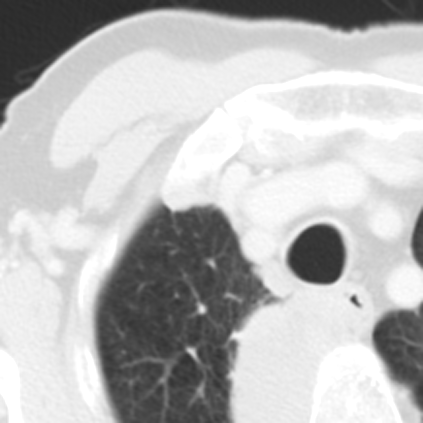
Chest CT, series of six magnified axial images, cranial to caudal, lung window settings.
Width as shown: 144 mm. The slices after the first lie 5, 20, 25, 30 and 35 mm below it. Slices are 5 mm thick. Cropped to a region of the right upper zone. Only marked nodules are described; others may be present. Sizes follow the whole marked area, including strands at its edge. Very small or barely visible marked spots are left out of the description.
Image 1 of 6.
There is a solid lesion in the right upper lung, measuring about 17 x 13 mm.
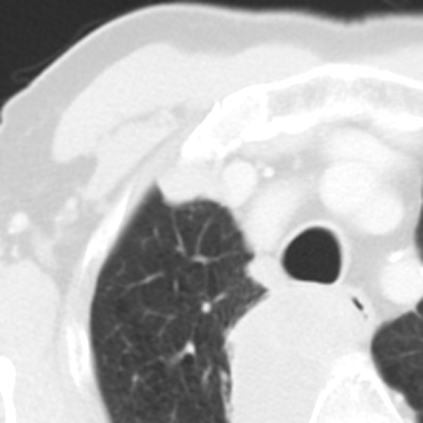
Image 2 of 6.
An irregular mass or group of merging nodules is seen in the right upper lung; it measures about 34 x 23 mm on this slice. It is of uniform soft-tissue density and hides the vessels within it.
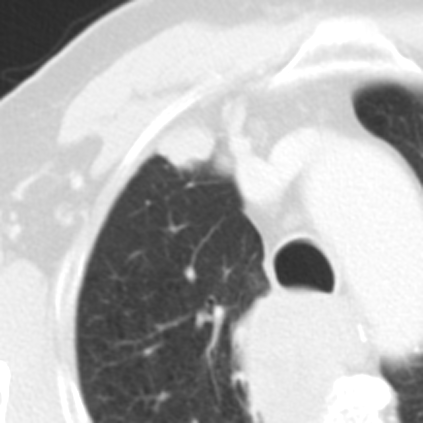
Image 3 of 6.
Solid lesion in the right upper zone, about 27 x 18 mm.
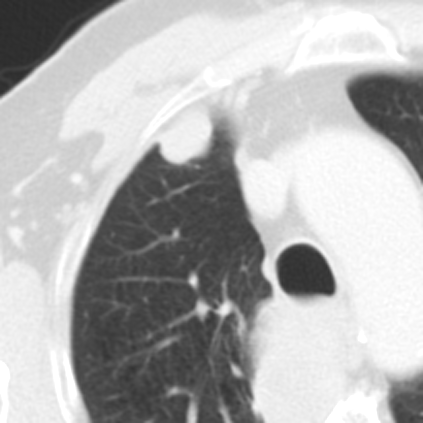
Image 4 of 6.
This slice shows a solid lesion of about 22 x 18 mm in the upper zone of the right lung.
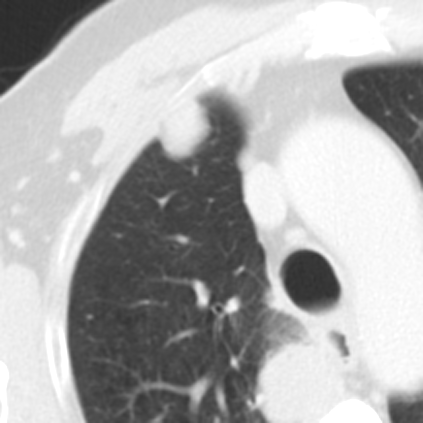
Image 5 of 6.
There is a solid lesion in the upper zone of the right lung, measuring about 22 x 16 mm.
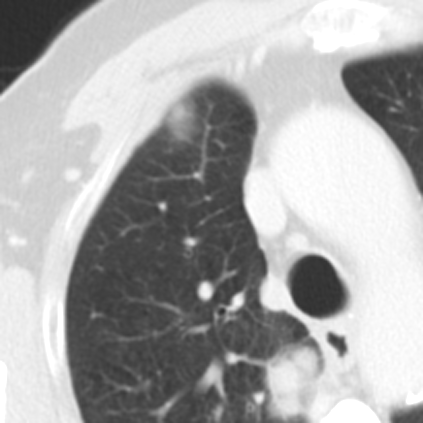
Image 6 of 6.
A solid lesion is seen in the right upper lung; it measures about 14 x 12 mm on this slice.
Summary: Solid lesion in the right upper lung, up to 34 mm on these images.